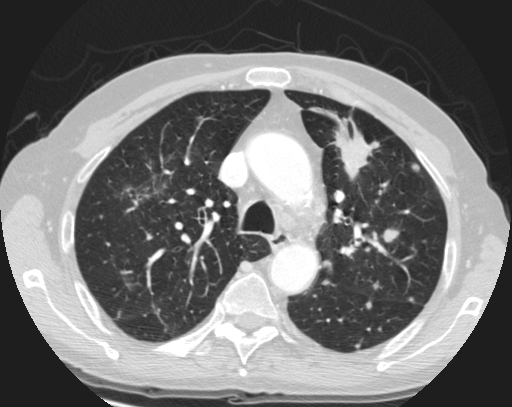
Chest CT with intravenous contrast, an overview slice, then enlarged views.
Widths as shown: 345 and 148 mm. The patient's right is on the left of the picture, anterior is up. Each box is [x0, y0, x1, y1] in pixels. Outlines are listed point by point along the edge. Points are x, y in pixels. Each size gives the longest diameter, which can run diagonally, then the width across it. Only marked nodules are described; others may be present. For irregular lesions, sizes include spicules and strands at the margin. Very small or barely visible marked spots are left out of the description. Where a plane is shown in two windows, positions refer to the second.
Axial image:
This slice shows at least eight lesions. (1) Nodule, 6 x 3 mm, in the left upper lung, posteriorly, within [321, 280, 329, 285]. (2) 6 mm solid nodule in the left upper lobe, within [323, 261, 331, 267]. (3) Irregular mass or group of merging nodules, 38 x 30 mm, in the left upper lobe, anterior, outline 341,126 335,132 335,143 341,149 345,171 353,180 367,163 369,152 380,144 376,141 367,144 356,128 354,135 349,137 344,126. (4) 5 mm nodule in the left upper zone, posterior, away from the chest wall, at (369, 305). (5) 6 x 4 mm nodule in the upper zone of the left lung, posteriorly, surrounded by aerated lung, at (377, 285). (6) Solid nodule, 12 x 9 mm, in the left lung, outline 384,239 385,241 390,242 399,234 399,232 395,230 386,230 384,233. (7) 4 mm nodule in the upper zone of the left lung, posteriorly, close to the pleura, at (412, 299). (8) 7 x 5 mm nodule in the left upper zone, anterior, against the costal pleura, within [412, 163, 419, 171].
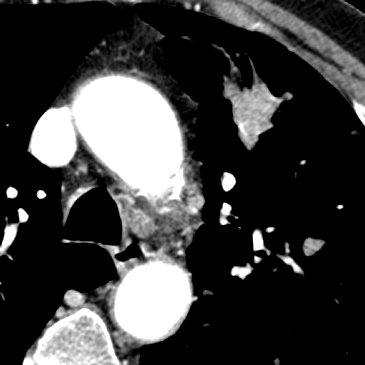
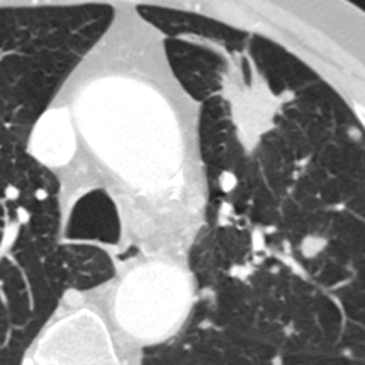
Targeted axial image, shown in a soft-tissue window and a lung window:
This slice shows at least seven lesions. (1) 6 x 3 mm nodule in the left lung, within [198, 320, 211, 328]. (2) 6 mm solid nodule in the left lung, outline 201,289 203,299 215,293 213,289. (3) 38 x 30 mm group of merging nodules or irregular mass in the left upper lobe, outline 231,65 221,75 221,94 231,104 237,139 251,155 274,127 278,108 296,95 289,90 274,94 256,68 252,69 252,80 244,83 236,65. (4) 6 x 4 mm nodule in the left lung, away from the chest wall, within [285, 322, 294, 334]. (5) 11 x 9 mm solid nodule in the left lung, outline 302,252 304,256 312,258 327,245 327,241 320,237 306,237 302,243. (6) Nodule, 4 mm, in the left lung, close to the pleura, within [344, 348, 352, 357]. (7) Nodule, 7 x 5 mm, in the left lung, against the costal pleura, within [348, 126, 361, 140].
Summary: These slices show multiple lesions in the left lung.